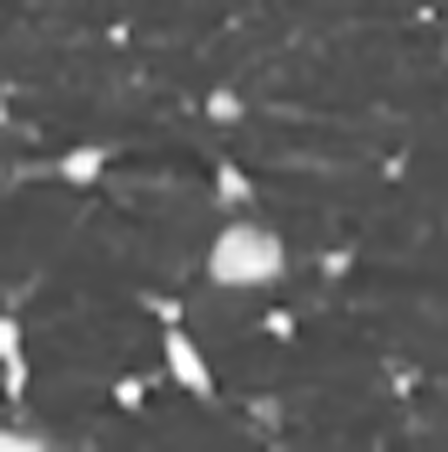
CT of the chest, sagittal reformatted image, magnified, lung window (level -600, width 1500 HU).
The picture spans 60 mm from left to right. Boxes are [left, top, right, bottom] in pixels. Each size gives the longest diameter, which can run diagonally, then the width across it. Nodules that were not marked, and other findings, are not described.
FINDINGS: There is a solid nodule in the lung, measuring about 1.1 x 0.8 cm. Position: [205, 235, 285, 281].